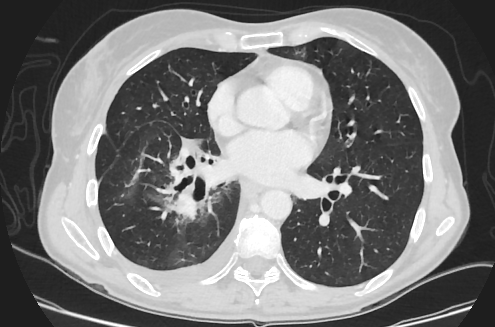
CT of the chest, contrast-enhanced, five axial slices from top to bottom, lung window.
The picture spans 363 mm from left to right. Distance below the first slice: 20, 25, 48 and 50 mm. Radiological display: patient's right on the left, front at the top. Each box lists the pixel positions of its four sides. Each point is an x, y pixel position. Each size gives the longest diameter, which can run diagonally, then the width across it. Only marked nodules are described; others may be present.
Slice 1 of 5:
This slice shows two pulmonary nodules. (1) Nodule, 4 x 2 mm, in the left lung, anteriorly, at (297, 53). (2) 4 x 2 mm nodule in the left lung, anteriorly, at (304, 55).
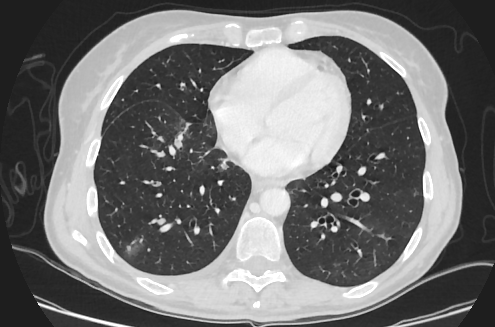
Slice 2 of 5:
Nodule in the right lower zone, posteriorly, peripheral, about 5 x 3 mm. Position: (129, 248).
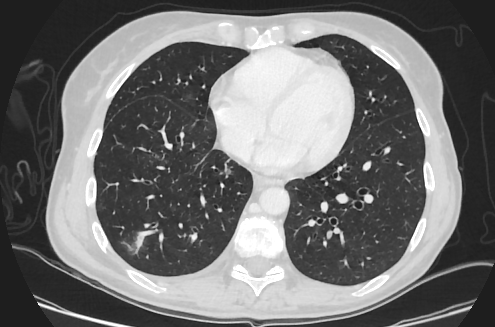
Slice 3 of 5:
There are two pulmonary nodules on this slice. (1) Solid nodule, 7 x 4 mm, in the right basal zone, posterior, within left=136, top=237, right=142, bottom=245. (2) Nodule, 3 mm, in the right basal zone, at (229, 170).
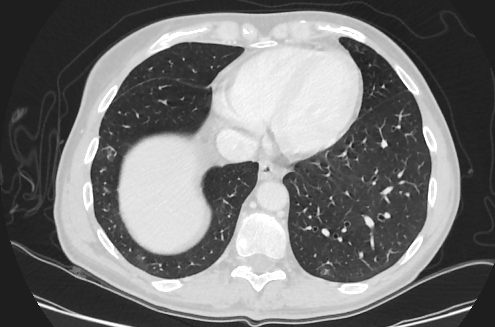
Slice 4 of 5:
There is a nodule in the left lower lung, posterior, measuring about 4 mm. Position: (326, 271).
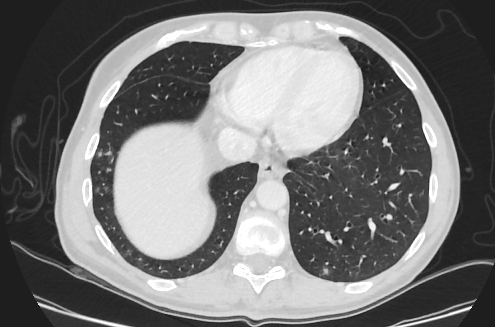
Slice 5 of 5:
There are four pulmonary nodules on this slice. (1) Nodule, 5 x 3 mm, in the right basal zone, peripheral, at (101, 153). (2) 6 x 4 mm nodule in the right basal zone, subpleural, within left=104, top=151, right=112, bottom=156. (3) Nodule, 4 mm, in the right basal lung, at (109, 170). (4) Nodule, 6 mm, in the lower zone of the left lung, posteriorly, subpleural, within left=323, top=268, right=329, bottom=275.
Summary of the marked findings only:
Multiple pulmonary nodules in both lungs.